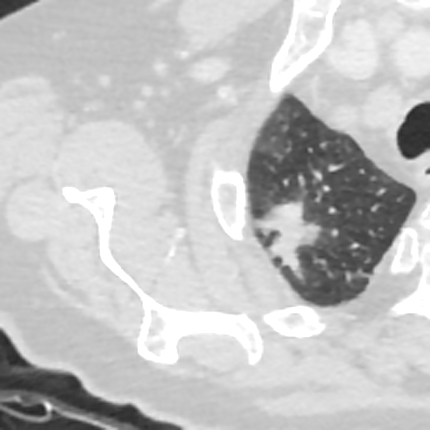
CT of the chest, targeted axial slice, lung window.
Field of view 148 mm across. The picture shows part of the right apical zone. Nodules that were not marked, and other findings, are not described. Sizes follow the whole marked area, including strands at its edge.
{"findings": "A solid nodule is seen in the apical zone of the right lung, close to the pleura; it measures about 27 by 22 mm on this slice.", "appearance": "It is of uniform soft-tissue density and hides the vessels within it.", "impression": "Solid nodule in the right apical zone, 27 mm."}